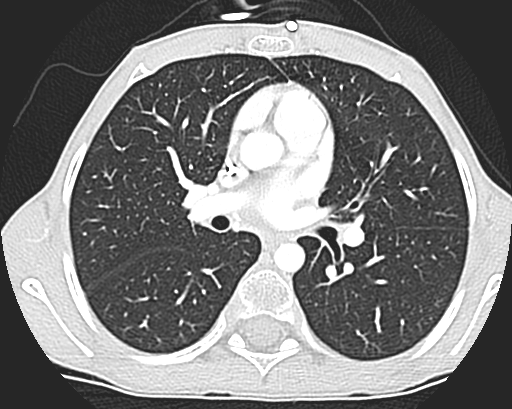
Chest CT, contrast-enhanced, three axial slices from top to bottom, lung window.
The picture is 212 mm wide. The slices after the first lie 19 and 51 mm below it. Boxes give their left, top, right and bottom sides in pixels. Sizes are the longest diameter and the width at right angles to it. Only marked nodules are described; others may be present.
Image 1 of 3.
No marked nodule on this slice.
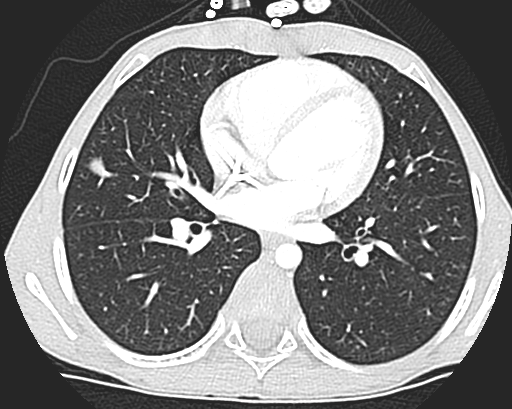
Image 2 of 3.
A solid nodule is seen in the right lung; it measures about 9 x 7 mm on this slice. It lies within left=89, top=158, right=108, bottom=176.
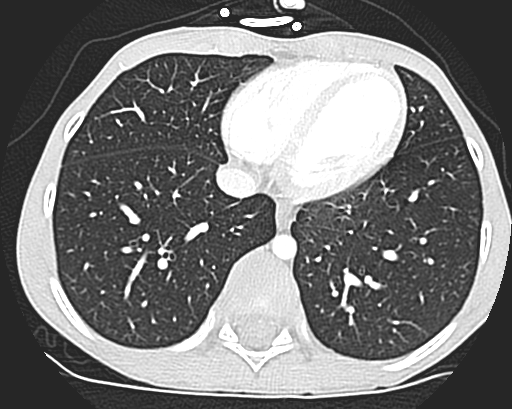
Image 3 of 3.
No marked nodule on this slice.
Summary: Solid nodule in the right lung, up to 9 mm on these images.